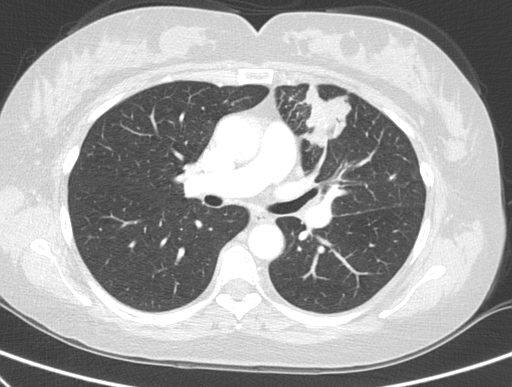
CT of the lungs, contrast-enhanced, axial image, lung window (level -600, width 1500 HU).
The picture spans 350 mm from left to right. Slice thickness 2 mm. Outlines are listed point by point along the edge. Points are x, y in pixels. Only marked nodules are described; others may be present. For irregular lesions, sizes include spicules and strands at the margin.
- Findings: Irregular solid mass in the left lung, anteriorly, about 4.0 x 3.2 cm.
- Appearance: It is of uniform soft-tissue density and hides the vessels within it.
- Position: 311,87 307,94 307,100 312,105 308,124 315,127 307,136 321,144 343,130 349,107 345,102 347,97 324,101.
- Impression: Left lung: solid mass, 4.0 cm.